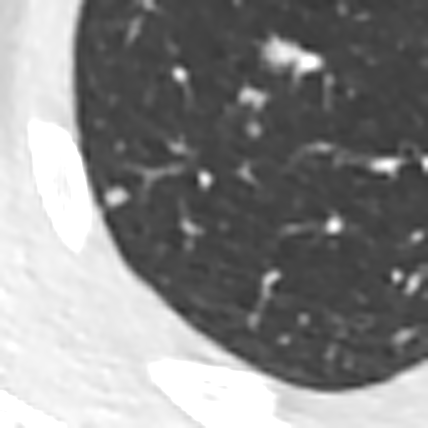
Chest CT, three magnified axial slices from top to bottom, lung window settings.
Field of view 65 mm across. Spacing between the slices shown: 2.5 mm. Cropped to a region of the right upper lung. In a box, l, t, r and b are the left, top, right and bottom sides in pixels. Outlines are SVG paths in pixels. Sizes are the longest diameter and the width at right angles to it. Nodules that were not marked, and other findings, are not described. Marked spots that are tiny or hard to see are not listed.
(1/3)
This slice shows three pulmonary nodules. (1) Nodule, 0.4 x 0.3 cm, in the right lung, in contact with the chest wall pleura, within l=105, t=189, r=128, b=208. (2) 0.3 x 0.3 cm nodule in the right upper zone, within l=239, t=90, r=257, b=107. (3) Nodule, 0.7 x 0.5 cm, in the right lung, surrounded by aerated lung, within l=264, t=40, r=307, b=69.
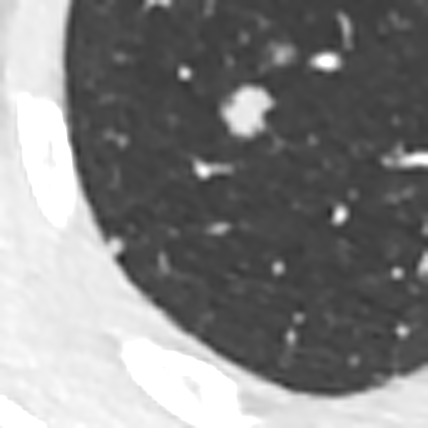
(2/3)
This slice shows two pulmonary nodules. (1) Nodule, 0.8 x 0.8 cm, in the upper zone of the right lung, within l=224, t=86, r=278, b=138. (2) 0.5 x 0.4 cm nodule in the right lung, outline M269 52L271 68L297 62L295 45H276Z.
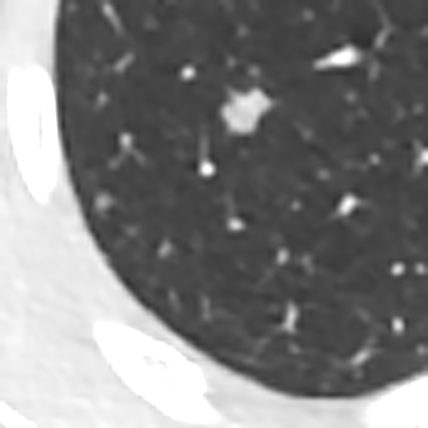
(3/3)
A nodule is seen in the right upper lung; it measures about 0.9 x 0.7 cm on this slice. It lies within l=219, t=95, r=268, b=143.
Conclusion: These slices show multiple nodules in the right lung.